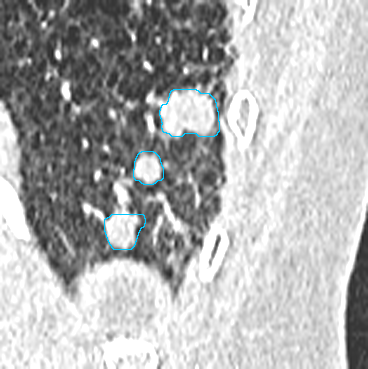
Thoracic CT, coronal reformat, magnified, lung window settings.
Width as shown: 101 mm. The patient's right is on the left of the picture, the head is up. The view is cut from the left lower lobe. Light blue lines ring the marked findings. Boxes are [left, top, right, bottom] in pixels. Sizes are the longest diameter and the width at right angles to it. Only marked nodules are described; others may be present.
Three nodules are seen on this plane. (1) 12 x 10 mm nodule in the left lung, within [106, 216, 143, 247]. (2) Nodule, 9 mm, in the left lung, within [135, 153, 161, 182]. (3) 16 x 15 mm solid nodule in the left lower lobe, within [161, 91, 217, 134].